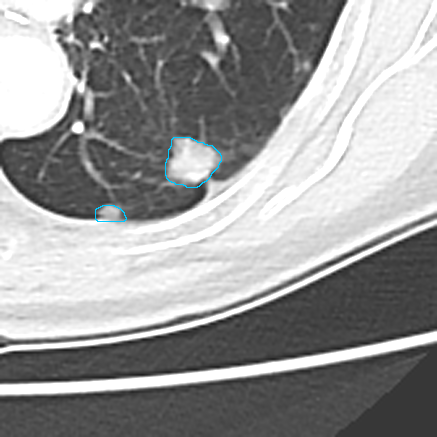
Thoracic CT, targeted axial slice, lung window settings.
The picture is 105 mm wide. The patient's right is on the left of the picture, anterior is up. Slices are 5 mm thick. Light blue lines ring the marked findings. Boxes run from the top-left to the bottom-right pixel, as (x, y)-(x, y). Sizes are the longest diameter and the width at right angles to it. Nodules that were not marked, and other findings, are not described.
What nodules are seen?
Two nodules are seen on this slice. (1) Nodule, 7 x 4 mm, abutting the pleura, within (97, 207)-(124, 219). (2) Solid nodule, 13 x 12 mm, within (167, 139)-(219, 185).